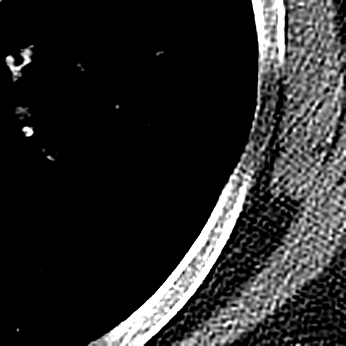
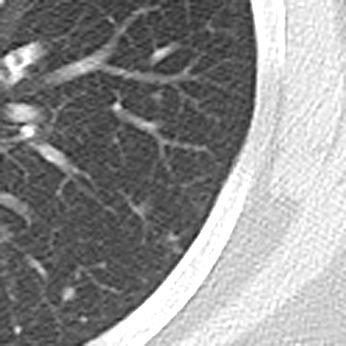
Thoracic CT, magnified transverse slice, shown in a soft-tissue window and a lung window.
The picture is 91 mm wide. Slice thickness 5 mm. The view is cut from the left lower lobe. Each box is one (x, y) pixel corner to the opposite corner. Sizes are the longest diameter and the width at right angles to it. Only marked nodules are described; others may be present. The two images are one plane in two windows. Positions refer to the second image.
This slice shows two pulmonary nodules. (1) 5 mm nodule in the left lung, within (62, 287) to (77, 300). (2) Nodule, 6 x 4 mm, in the left lower lobe, within (167, 232) to (186, 256).